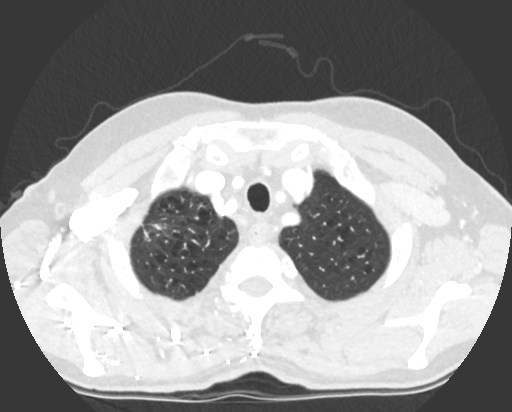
CT of the chest, contrast-enhanced, series of five axial images, cranial to caudal, lung window (level -600, width 1500 HU).
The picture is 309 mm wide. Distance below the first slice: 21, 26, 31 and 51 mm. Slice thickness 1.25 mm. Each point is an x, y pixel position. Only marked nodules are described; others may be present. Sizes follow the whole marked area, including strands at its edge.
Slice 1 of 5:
No nodule is recorded at this level.
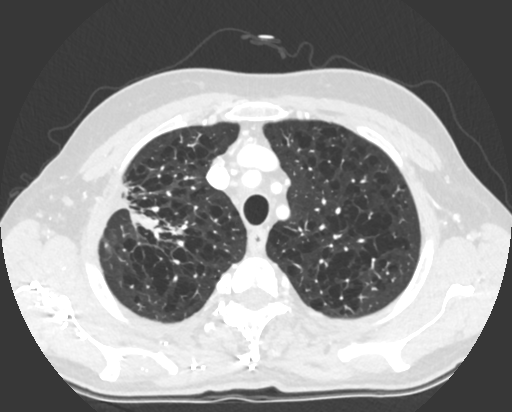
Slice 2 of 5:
Solid mass in the right upper lobe, about 3.9 x 3.1 cm. Position: (118, 202).
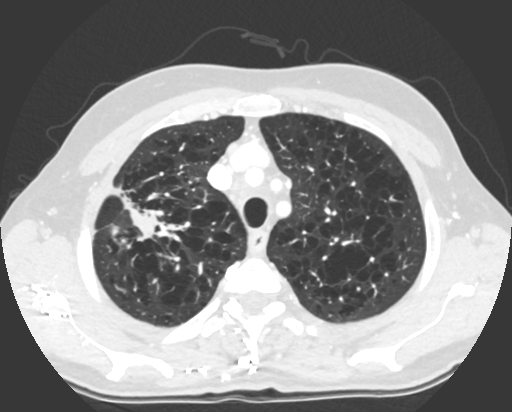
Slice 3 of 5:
This slice shows a solid mass of about 5.3 x 2.0 cm in the right upper lobe. Position: (146, 223).
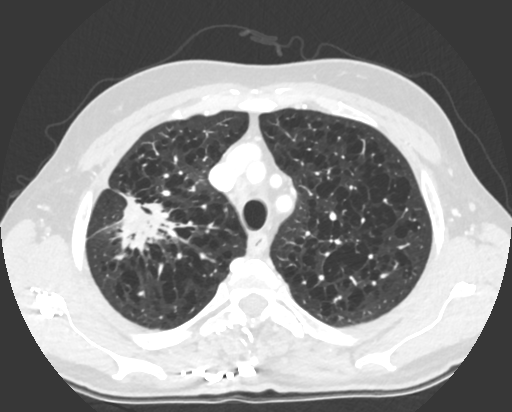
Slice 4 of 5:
This slice shows a solid mass of about 4.1 x 3.4 cm in the right upper lobe. Location on the image: (137, 226).
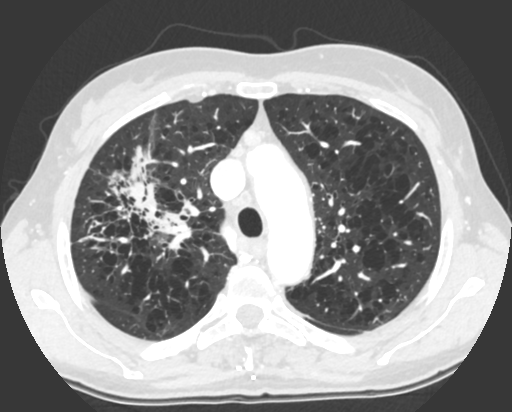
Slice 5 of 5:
There is a solid mass in the right upper lobe, measuring about 5.0 x 2.5 cm. Location on the image: (171, 223).
Impression: Solid mass in the right upper lobe, up to 5.3 cm on these images.